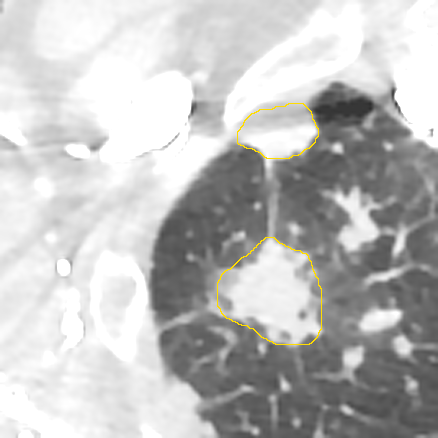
CT of the chest, enlarged transverse slice, lung window.
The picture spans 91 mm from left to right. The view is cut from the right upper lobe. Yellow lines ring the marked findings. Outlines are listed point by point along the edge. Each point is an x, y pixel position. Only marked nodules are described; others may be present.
This slice shows two pulmonary nodules. (1) Solid nodule, 23 x 21 mm, in the right lung, outline (266, 239) (223, 275) (219, 305) (227, 316) (276, 342) (308, 342) (319, 328) (316, 279) (305, 255). (2) Solid nodule, 16 x 10 mm, in the right upper lobe, outline (316, 129) (302, 105) (289, 105) (252, 115) (239, 132) (239, 142) (267, 156) (288, 156) (308, 146).